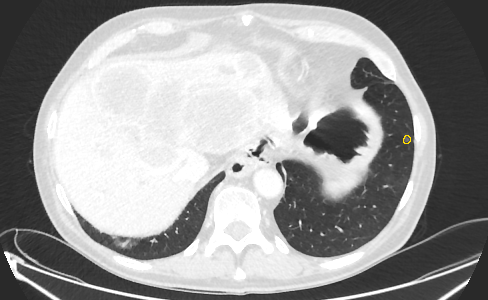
Chest CT, contrast-enhanced, transverse slice, lung window (level -550, width 1400 HU).
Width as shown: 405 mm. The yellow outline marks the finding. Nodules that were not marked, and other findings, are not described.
Findings: Nodule in the left basal zone, peripheral, about 6 mm.
Impression: Nodule in the left basal zone, 6 mm.